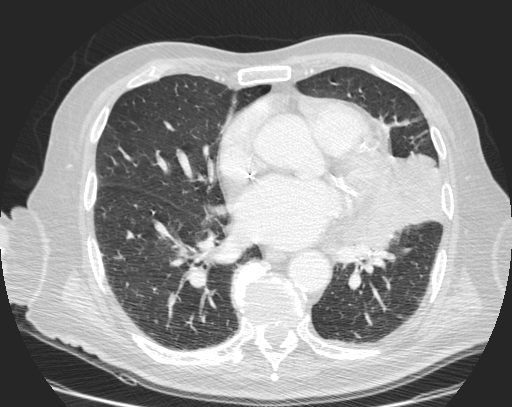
Thoracic CT with intravenous contrast, axial slice at the level of the middle lung zones, lung window settings.
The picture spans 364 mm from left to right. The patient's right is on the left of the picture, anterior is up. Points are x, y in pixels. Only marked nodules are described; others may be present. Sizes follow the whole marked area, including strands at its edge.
Findings: This slice shows a lobulated or irregular solid mass of about 98 by 57 mm in the left mid zone. Location on the image: (412, 193).
Impression: Solid mass in the left mid lung, 98 mm. A lung mass over 3 cm is treated as cancer until proven otherwise and usually needs PET/CT and tissue sampling.